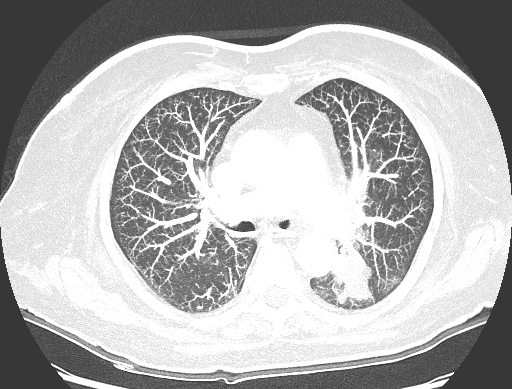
CT of the chest, contrast-enhanced, axial MIP over 11 mm, lung window (level -600, width 1500 HU).
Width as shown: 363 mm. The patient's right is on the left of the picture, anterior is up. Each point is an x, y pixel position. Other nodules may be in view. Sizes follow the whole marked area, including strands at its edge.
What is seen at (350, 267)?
Irregularly shaped solid mass in the left mid zone, posterior, about 52 x 33 mm.